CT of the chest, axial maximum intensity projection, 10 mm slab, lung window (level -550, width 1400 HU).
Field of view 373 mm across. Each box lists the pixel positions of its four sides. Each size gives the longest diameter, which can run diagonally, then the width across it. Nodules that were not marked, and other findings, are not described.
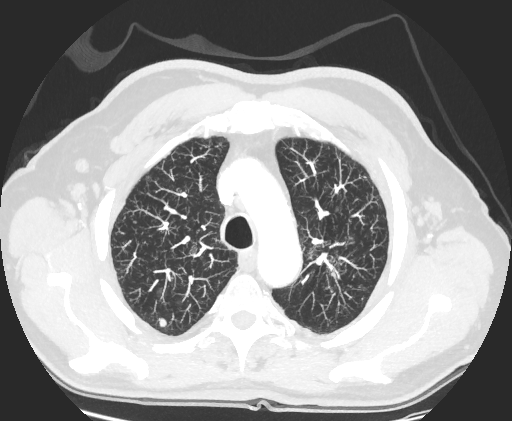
This projection shows a solid nodule of about 0.8 x 0.7 cm in the right upper zone, posteriorly. Its bounding box is left=159, top=317, right=167, bottom=327.